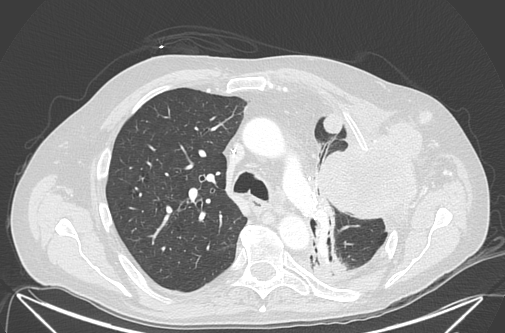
CT of the lungs with intravenous contrast, series of five axial images, cranial to caudal, lung window.
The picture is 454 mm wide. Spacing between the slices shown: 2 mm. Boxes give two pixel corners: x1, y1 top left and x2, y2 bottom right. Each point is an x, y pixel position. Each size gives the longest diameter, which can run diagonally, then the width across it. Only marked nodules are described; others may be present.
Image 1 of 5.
Solid nodule in the left lung, anterior, about 20 x 16 mm. It is dense throughout, with no ground-glass part. It lies within x1=324 y1=116 x2=343 y2=132.
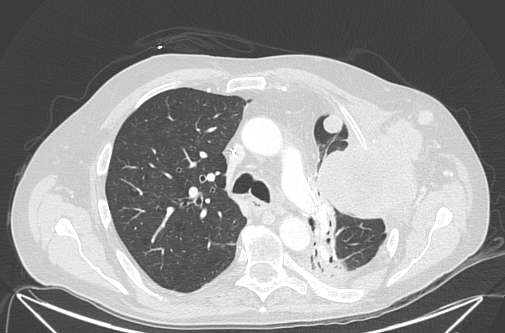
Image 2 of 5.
At this level it is about 18 x 16 mm. Its bounding box is x1=324 y1=115 x2=341 y2=132.
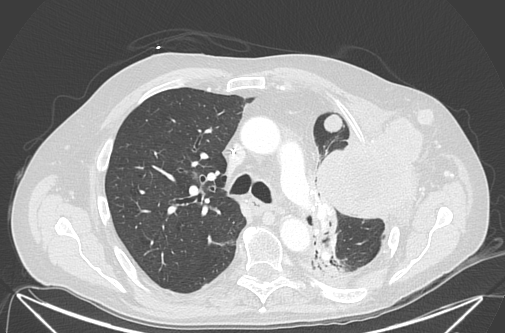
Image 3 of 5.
At this level it is about 17 x 14 mm. It lies within x1=325 y1=116 x2=341 y2=130.
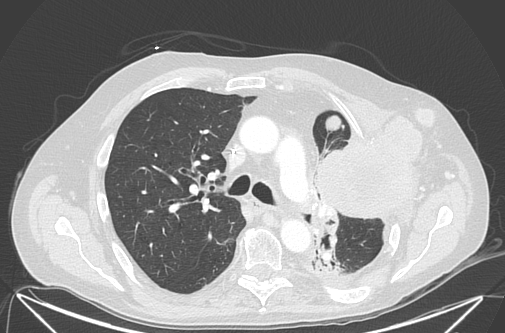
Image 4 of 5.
It measures about 14 x 11 mm on this slice. It is larger on the slices above. Its bounding box is x1=327 y1=117 x2=340 y2=129.
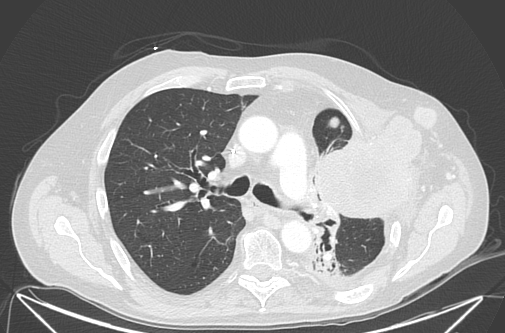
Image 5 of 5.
The nodule measures about 8 x 5 mm here. This slice passes near its lower edge. Location on the image: (334, 121).
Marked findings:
Solid nodule in the left lung, up to 20 mm on these images.